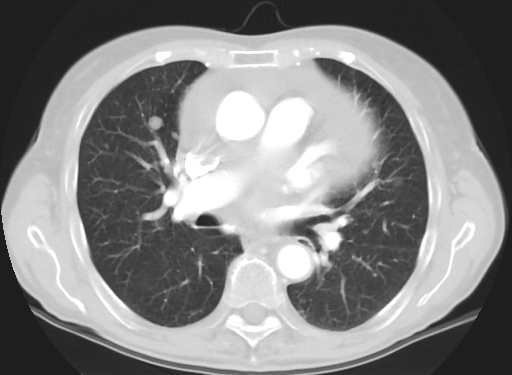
CT of the lungs, contrast-enhanced, series of six axial images, cranial to caudal, lung window.
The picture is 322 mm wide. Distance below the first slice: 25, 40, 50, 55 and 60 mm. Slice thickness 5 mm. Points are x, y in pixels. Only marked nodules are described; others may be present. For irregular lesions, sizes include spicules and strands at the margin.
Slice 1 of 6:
There are two pulmonary nodules on this slice. (1) Nodule, 9 mm, in the right mid zone, anteriorly, at (156, 122). (2) Nodule, 4 mm, in the right mid lung, anterior, abutting the mediastinal or hilar structures, at (175, 134).
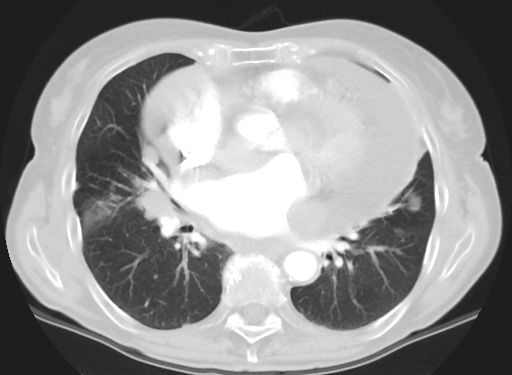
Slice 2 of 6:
This slice shows at least three lesions. (1) Nodule, 14 by 8 mm, in the right lung, at (149, 152). (2) Group of merging nodules or irregular mass, 34 by 20 mm, in the right mid zone, abutting the mediastinal or hilar structures, at (157, 205). (3) Nodule, 11 by 10 mm, in the left lung, at (415, 203).
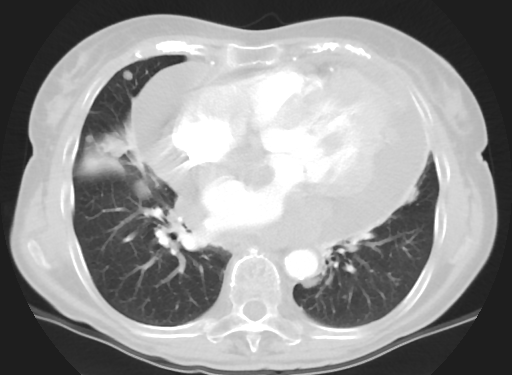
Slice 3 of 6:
There are two pulmonary nodules on this slice. (1) 4 mm nodule in the right lower zone, at (90, 138). (2) 8 by 6 mm nodule in the right lower lung, anterior, close to the pleura, at (128, 75).
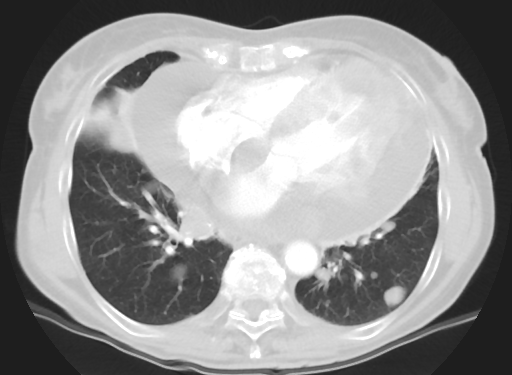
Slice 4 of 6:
Four nodules are seen on this slice. (1) 12 by 8 mm solid nodule in the left basal zone, at (324, 275). (2) Nodule, 5 mm, in the left basal lung, away from the chest wall, at (374, 275). (3) Nodule, 10 by 6 mm, in the left basal zone, at (388, 227). (4) 16 by 12 mm nodule in the left basal zone, posterior, against the costal pleura, at (394, 295).
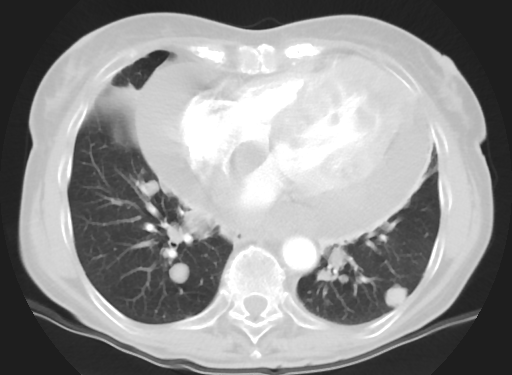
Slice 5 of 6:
At least four nodules are seen on this slice. (1) 11 by 9 mm nodule in the lower zone of the right lung, at (152, 187). (2) Nodule, 14 by 14 mm, in the right lower zone, posteriorly, surrounded by aerated lung, at (179, 273). (3) Irregular nodule or cluster of touching nodules, 25 by 19 mm, in the left basal zone, at (338, 260). (4) 17 by 13 mm nodule in the left basal zone, posteriorly, in contact with the chest wall pleura, at (396, 295).
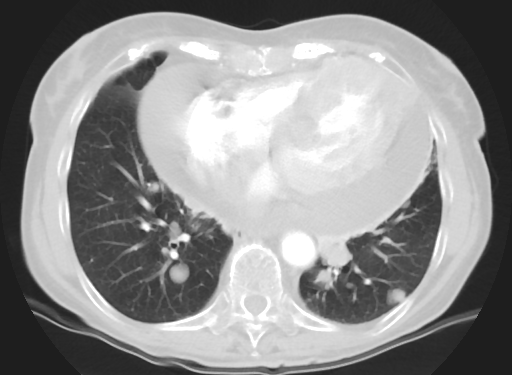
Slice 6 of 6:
There are five pulmonary nodules on this slice. (1) 11 by 8 mm nodule in the right lower lung, away from the chest wall, at (175, 229). (2) 14 by 12 mm nodule in the right lower zone, posteriorly, surrounded by aerated lung, at (179, 273). (3) 14 by 11 mm solid nodule in the left basal zone, at (324, 277). (4) 19 by 17 mm solid nodule in the left basal zone, at (337, 256). (5) Nodule, 14 by 10 mm, in the left basal zone, posterior, at (395, 295).
IMPRESSION: Multiple pulmonary lesions in both lungs.